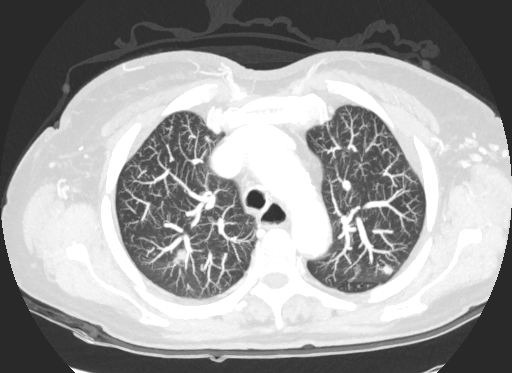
CT of the lungs, 10 mm axial MIP, lung window.
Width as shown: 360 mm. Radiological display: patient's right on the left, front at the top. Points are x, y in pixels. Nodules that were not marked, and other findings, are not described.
Findings: This projection shows two pulmonary nodules. (1) Solid lung nodule, 13 by 12 mm, in the right lung, posterior, at (183, 256). (2) Solid lung nodule, 8 by 6 mm, in the left upper lung, posterior, at (387, 270).
Summary: Multiple pulmonary nodules in both lungs, up to 13 mm here.